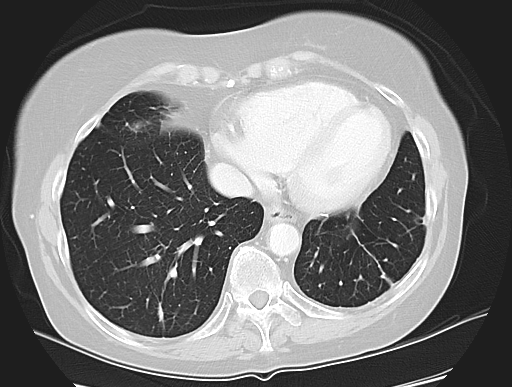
CT of the lungs, six axial slices from top to bottom, lung window settings.
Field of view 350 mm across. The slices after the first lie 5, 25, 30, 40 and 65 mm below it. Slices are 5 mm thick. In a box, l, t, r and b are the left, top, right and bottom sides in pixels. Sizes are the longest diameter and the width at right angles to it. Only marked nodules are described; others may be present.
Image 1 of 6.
No marked nodule on this slice.
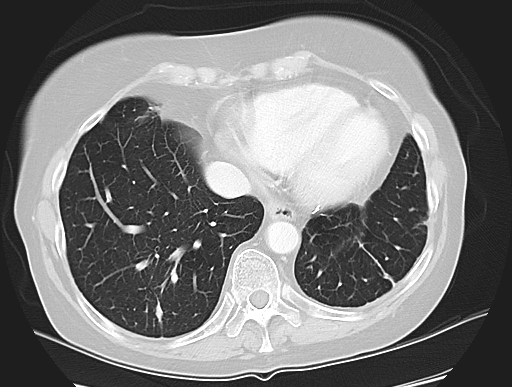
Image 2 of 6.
No marked nodule on this slice.
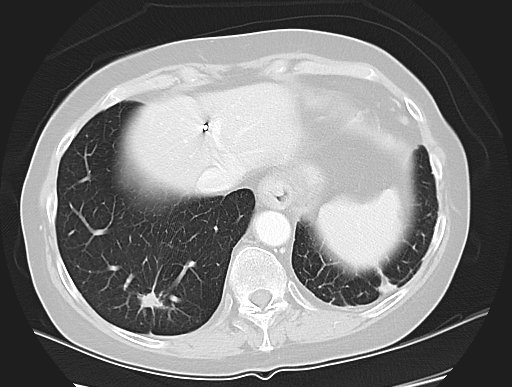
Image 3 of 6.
There is a solid nodule in the right lower lobe, posterior, measuring about 1.3 x 1.1 cm. Its bounding box is l=142, t=292, r=160, b=307.
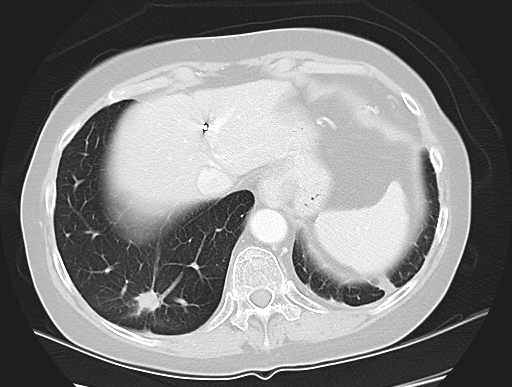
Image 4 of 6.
A solid nodule is seen in the right lower lobe, posteriorly; it measures about 1.7 x 1.5 cm on this slice. Position: l=136, t=291, r=160, b=310.
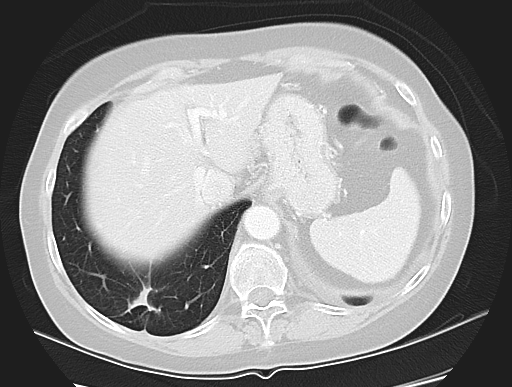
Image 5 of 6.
There is a solid nodule in the right lower lobe, posterior, measuring about 1.6 x 0.9 cm. It lies within l=134, t=288, r=150, b=306.
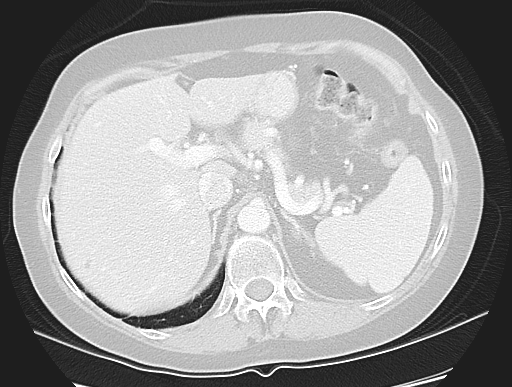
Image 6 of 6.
No marked nodule on this slice.
Summary: Solid nodule in the right lower lobe, up to 1.7 cm on these images.